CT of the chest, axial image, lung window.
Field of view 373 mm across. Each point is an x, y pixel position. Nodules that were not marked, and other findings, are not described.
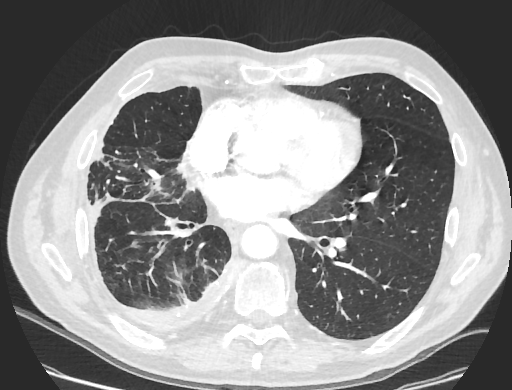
{"findings": "This slice shows a solid nodule of about 5 x 3 mm in the right lung.", "position": "(160, 244)."}